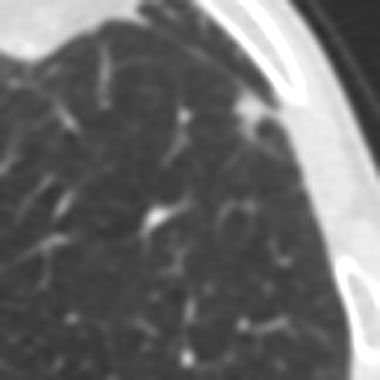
CT of the lungs, enlarged transverse slice, lung window (level -550, width 1400 HU).
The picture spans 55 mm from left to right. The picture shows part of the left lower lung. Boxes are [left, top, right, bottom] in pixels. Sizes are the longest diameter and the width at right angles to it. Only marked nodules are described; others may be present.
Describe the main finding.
Nodule in the left lower lung, abutting the pleura, about 8 by 6 mm.
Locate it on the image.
Position: [236, 86, 276, 142].